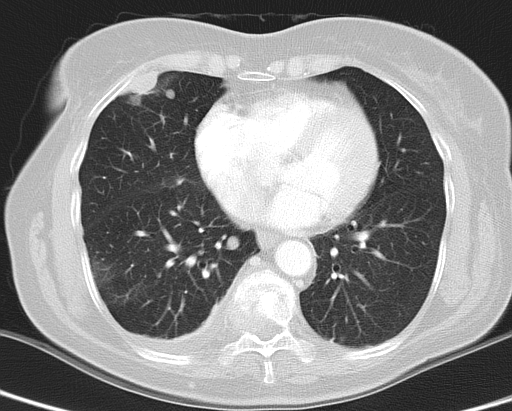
Chest CT, contrast-enhanced, transverse slice, lung window.
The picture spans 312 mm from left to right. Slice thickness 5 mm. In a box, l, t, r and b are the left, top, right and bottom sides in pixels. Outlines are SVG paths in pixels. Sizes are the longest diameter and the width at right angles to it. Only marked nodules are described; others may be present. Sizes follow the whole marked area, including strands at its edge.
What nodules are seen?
This slice shows at least three nodules. (1) 29 x 14 mm cluster of touching nodules or irregular nodule in the right lung, anteriorly, outline M160 73H154L143 77L119 95L129 94V103L131 105L140 104L141 97L146 92L153 90L155 87L157 76Z. (2) Lung nodule, 5 mm, in the lower zone of the right lung, surrounded by aerated lung, within l=198, t=250, r=205, b=255. (3) Lung nodule, 8 mm, in the right lower zone, within l=227, t=238, r=238, b=249.